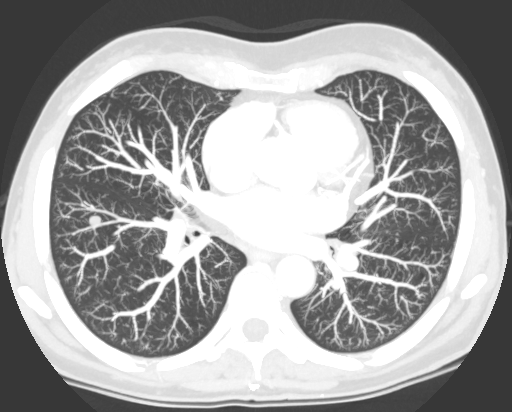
CT of the chest, contrast-enhanced, axial maximum intensity projection, 12 mm slab, lung window (level -600, width 1500 HU).
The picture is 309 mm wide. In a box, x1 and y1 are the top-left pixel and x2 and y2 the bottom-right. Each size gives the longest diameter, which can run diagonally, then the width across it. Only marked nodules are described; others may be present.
On this image: A solid lung nodule is seen in the right lung; it measures about 8 x 6 mm on this projection. Its bounding box is x1=89 y1=216 x2=101 y2=225.
IMPRESSION: Solid lung nodule in the right lung, mean diameter 7 mm.